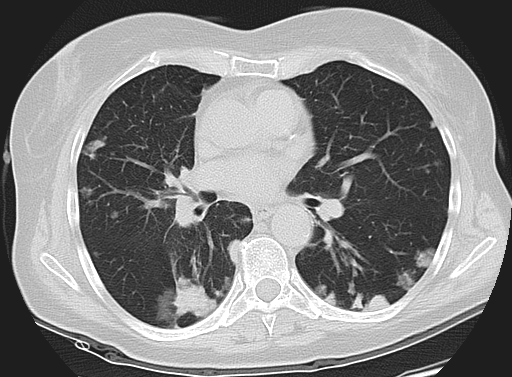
Thoracic CT, axial slice, lung window settings.
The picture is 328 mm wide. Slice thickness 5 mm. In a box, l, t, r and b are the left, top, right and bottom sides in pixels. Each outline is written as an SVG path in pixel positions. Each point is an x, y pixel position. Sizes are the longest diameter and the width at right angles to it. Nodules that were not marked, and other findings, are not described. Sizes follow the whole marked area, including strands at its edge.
On this image: This slice shows at least ten lesions. (1) Nodule, 9 mm, in the mid zone of the right lung, within l=80, t=187, r=92, b=199. (2) Nodule, 15 by 11 mm, in the mid zone of the right lung, outline M101 140H94L87 144L83 148L85 154L90 158H94L96 156V153L93 152L104 146V143Z. (3) Nodule, 4 mm, in the right mid zone, posteriorly, subpleural, at (96, 254). (4) 5 mm nodule in the right mid lung, surrounded by aerated lung, within l=112, t=211, r=119, b=218. (5) 41 by 30 mm solid mass in the lower zone of the right lung, posteriorly, outline M189 277L178 278L171 290L158 297L156 318L170 327H175L180 319L186 315L204 317L217 308V303L205 292L203 287L197 285Z. (6) Nodule, 6 by 3 mm, in the left mid lung, posterior, surrounded by aerated lung, at (355, 272). (7) Cluster of touching nodules or irregular nodule, 30 by 17 mm, in the lower zone of the left lung, posterior, outline M349 284V291L357 298L350 308H362L365 311L390 304L384 296L377 295L363 305L362 294L359 293L356 297L354 295L353 283Z. (8) 16 by 12 mm solid nodule in the lower zone of the left lung, posteriorly, outline M413 269L401 275L397 280V283L407 292L414 284Z. (9) 16 by 9 mm solid nodule in the left lower zone, posteriorly, outline M433 248L426 249L421 253L416 260L417 266L422 268L428 266L432 257Z. (10) 4 mm nodule in the mid zone of the left lung, anterior, at (433, 126).
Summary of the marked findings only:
Multiple pulmonary lesions in both lungs, up to 41 mm here.